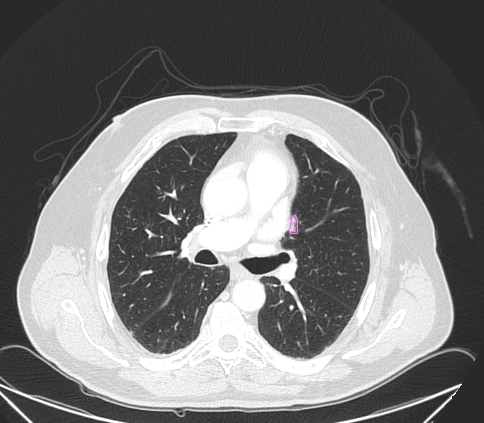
Chest CT, contrast-enhanced, axial slice, lung window.
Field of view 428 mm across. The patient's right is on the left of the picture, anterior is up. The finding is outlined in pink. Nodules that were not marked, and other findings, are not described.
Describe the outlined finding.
A solid lesion is seen in the left lung, against the mediastinum or hilum; it measures about 15 by 6 mm on this slice.